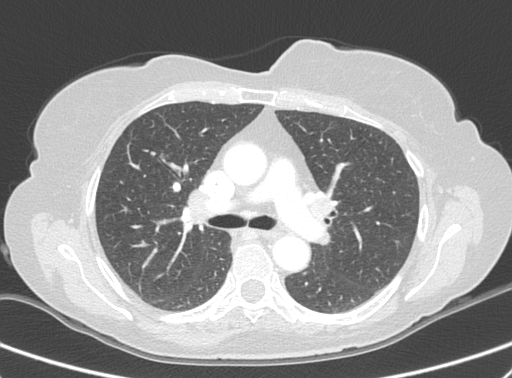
Chest CT, contrast-enhanced, transverse slice, lung window settings.
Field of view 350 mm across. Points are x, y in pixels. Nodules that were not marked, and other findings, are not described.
There are two pulmonary nodules on this slice. (1) 4 mm pulmonary nodule in the right lung, anterior, at (153, 153). (2) Solid pulmonary nodule, 4 mm, in the right lung, anteriorly, at (162, 156).